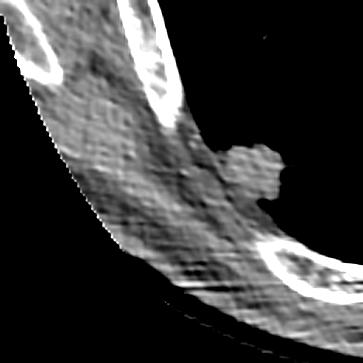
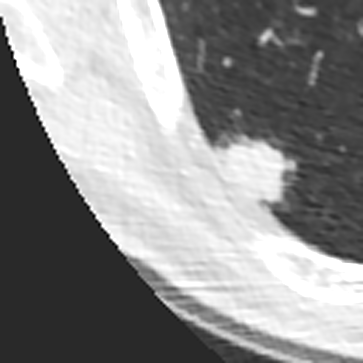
Thoracic CT, targeted axial slice, mediastinal window, then lung window.
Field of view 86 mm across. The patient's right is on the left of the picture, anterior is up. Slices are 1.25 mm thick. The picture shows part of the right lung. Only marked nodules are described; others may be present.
Solid lung nodule in the right lung, abutting the pleura, about 18 x 13 mm. It is dense throughout, with no ground-glass part. It is of soft-tissue attenuation, about 60 HU.